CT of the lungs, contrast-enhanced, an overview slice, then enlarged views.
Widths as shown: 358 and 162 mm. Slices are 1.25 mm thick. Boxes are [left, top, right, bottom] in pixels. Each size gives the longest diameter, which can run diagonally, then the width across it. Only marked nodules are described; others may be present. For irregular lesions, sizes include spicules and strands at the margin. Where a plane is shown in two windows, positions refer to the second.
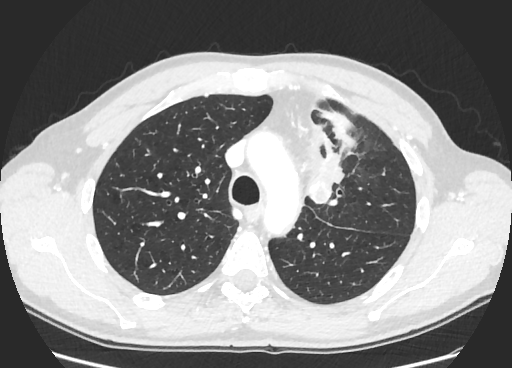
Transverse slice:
There is a solid mass in the left lung, measuring about 6.6 x 3.4 cm. Location on the image: [305, 111, 354, 204].
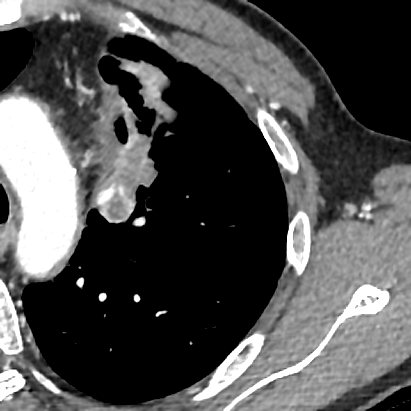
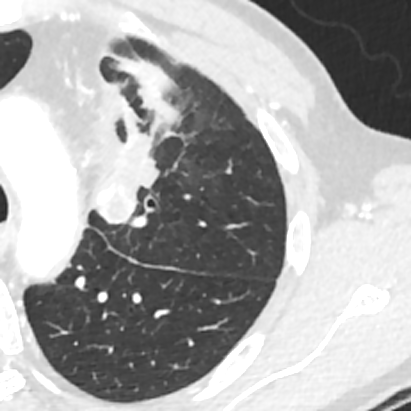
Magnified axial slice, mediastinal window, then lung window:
There is a solid mass in the lung, measuring about 6.6 x 3.4 cm. Position: [89, 59, 177, 225].
Impression: Solid mass in the left lung, up to 6.6 cm on these images.